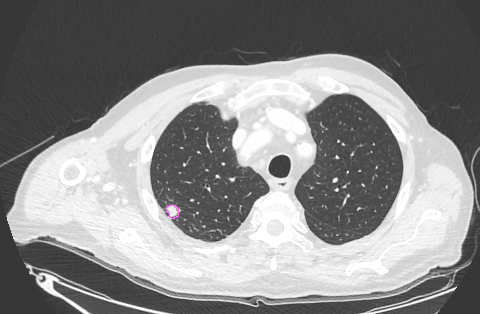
Chest CT, contrast-enhanced, axial slice, lung window (level -600, width 1500 HU).
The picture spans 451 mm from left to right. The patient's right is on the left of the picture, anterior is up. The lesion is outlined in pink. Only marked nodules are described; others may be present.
A solid lung nodule is seen in the right upper zone, posterior, in contact with the chest wall pleura; it measures about 12 by 10 mm on this slice. It is of uniform soft-tissue density and hides the vessels within it.